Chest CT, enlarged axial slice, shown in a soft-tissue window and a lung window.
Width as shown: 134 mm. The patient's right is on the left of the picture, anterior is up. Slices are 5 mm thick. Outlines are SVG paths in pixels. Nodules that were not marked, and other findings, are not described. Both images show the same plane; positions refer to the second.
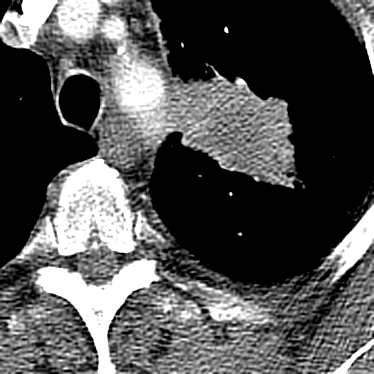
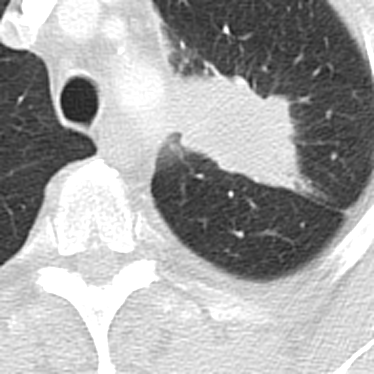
On this image: Solid mass in the lung, against the mediastinum or hilum, about 59 by 38 mm. It is of soft-tissue attenuation, about 60 HU. Its outline runs through M175 80L170 98L172 136L179 134L184 146L209 157L225 173L259 186L295 191L299 156L291 141L295 131L286 98L262 99L242 80L230 78Z.
IMPRESSION: 59 mm solid mass in the lung.